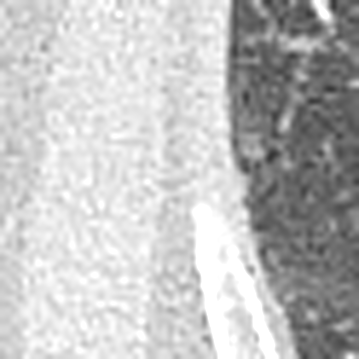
CT of the lungs, magnified axial image, lung window.
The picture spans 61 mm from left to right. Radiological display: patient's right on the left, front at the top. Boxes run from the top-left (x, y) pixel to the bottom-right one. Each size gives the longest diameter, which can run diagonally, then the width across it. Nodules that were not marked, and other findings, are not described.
Solid nodule in the lung, about 5 mm. It is larger on the slices above. Location on the image: (240, 133) to (265, 155).